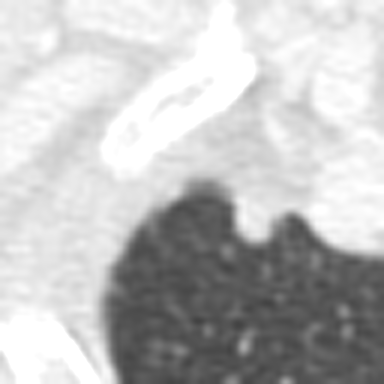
CT of the lungs, targeted axial slice, lung window.
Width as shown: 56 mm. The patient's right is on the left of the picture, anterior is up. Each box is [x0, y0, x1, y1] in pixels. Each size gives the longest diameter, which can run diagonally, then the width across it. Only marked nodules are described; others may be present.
FINDINGS: A solid nodule is seen in the lung; it measures about 0.6 x 0.4 cm on this slice. This slice passes near its upper edge. It lies within [240, 198, 269, 239].